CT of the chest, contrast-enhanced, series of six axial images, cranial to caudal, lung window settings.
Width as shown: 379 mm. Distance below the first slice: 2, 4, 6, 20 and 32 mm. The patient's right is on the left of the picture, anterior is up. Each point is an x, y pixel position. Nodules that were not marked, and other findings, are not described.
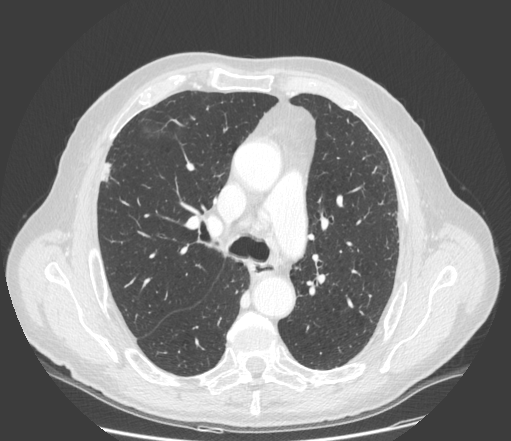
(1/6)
There is a lesion in the right lung, anteriorly, abutting the pleura, measuring about 16 by 7 mm. It lies at (108, 166).
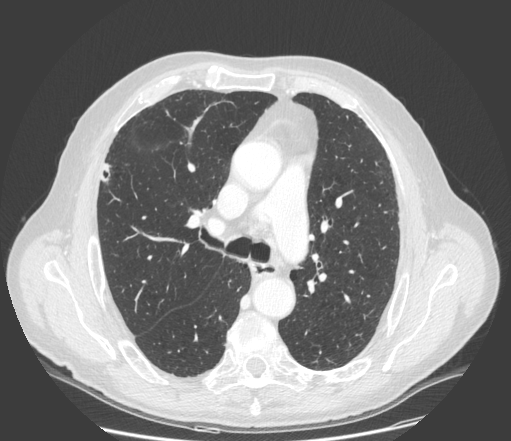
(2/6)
This slice shows an oval lesion of about 17 by 9 mm in the right lung, anterior, in contact with the chest wall pleura. A small air space lies inside it, an air bronchogram or a cavity. Position: (106, 176).
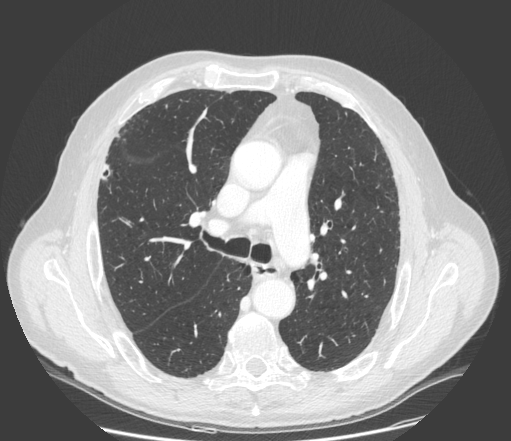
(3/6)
This slice shows a lesion of about 13 by 8 mm in the right lung, anterior, against the costal pleura. Position: (106, 172).
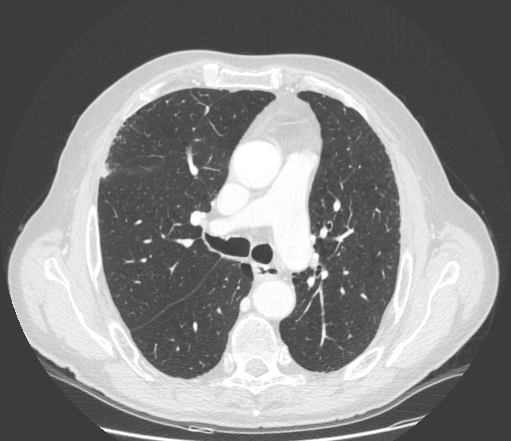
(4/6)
A lesion is seen in the right lung, anteriorly; it measures about 14 by 8 mm on this slice. It lies at (106, 171).
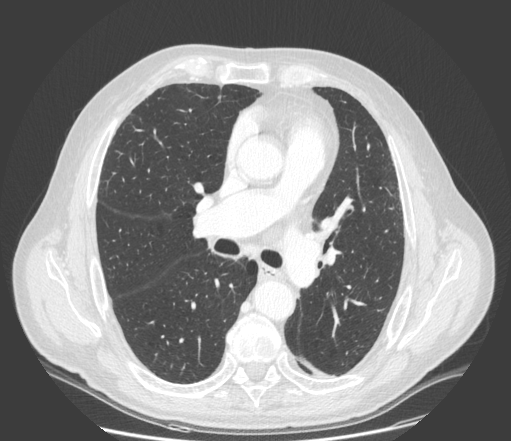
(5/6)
No nodule is recorded at this level.
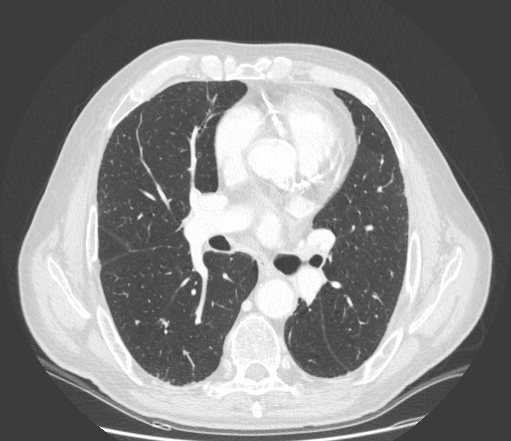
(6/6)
No nodule is recorded at this level.
Impression: Lesion in the right lung. It is 17 by 9 mm at its widest and spans 11 mm craniocaudally.